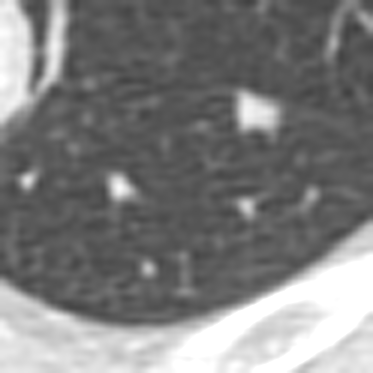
Chest CT, targeted transverse slice, lung window (level -600, width 1600 HU).
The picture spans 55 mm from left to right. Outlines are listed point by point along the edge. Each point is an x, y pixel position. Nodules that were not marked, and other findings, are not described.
FINDINGS: This slice shows a solid nodule of about 5 mm in the lung. It is larger on the slices below. Outline: (249, 103) (248, 124) (256, 131) (274, 130) (274, 115) (261, 103).